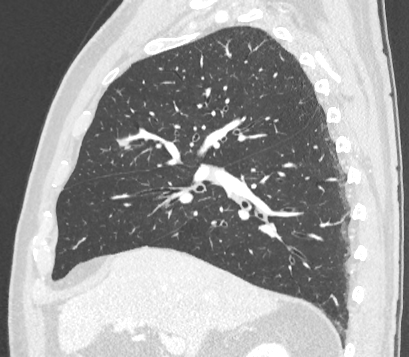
CT of the lungs, contrast-enhanced, sagittal reformat, lung window.
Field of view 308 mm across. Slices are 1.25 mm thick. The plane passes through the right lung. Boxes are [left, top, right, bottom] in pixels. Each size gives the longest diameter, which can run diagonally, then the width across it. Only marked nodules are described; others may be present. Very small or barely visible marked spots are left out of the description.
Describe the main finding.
Irregular nodule or cluster of touching nodules in the right lung, anteriorly, about 1.2 x 0.8 cm.
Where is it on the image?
Its bounding box is [118, 139, 131, 149].